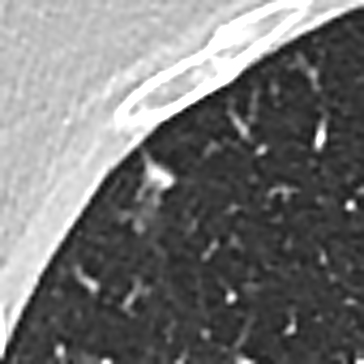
Thoracic CT, targeted transverse slice, lung window (level -500, width 1500 HU).
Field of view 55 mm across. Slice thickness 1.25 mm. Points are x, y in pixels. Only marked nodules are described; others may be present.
{"findings": "Solid nodule in the lung, about 6 x 3 mm.", "position": "(158, 175)."}